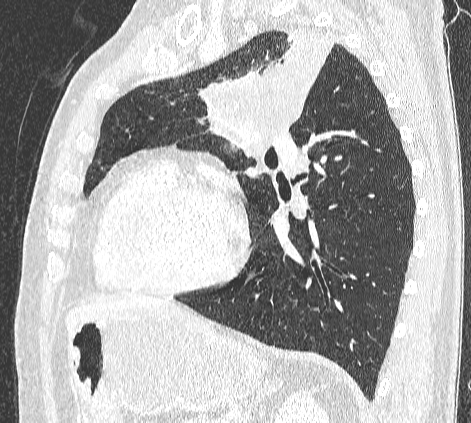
CT of the chest, contrast-enhanced, sagittal reformat, lung window.
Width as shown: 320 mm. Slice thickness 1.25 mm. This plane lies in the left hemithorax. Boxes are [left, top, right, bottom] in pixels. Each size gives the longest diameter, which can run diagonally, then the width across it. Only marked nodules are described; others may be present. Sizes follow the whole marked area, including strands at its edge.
FINDINGS: There is an irregularly shaped solid lung mass in the left upper lobe, measuring about 10.5 x 5.5 cm. Its bounding box is [198, 33, 334, 128].
IMPRESSION: Left upper lobe: solid lung mass, 10.5 cm.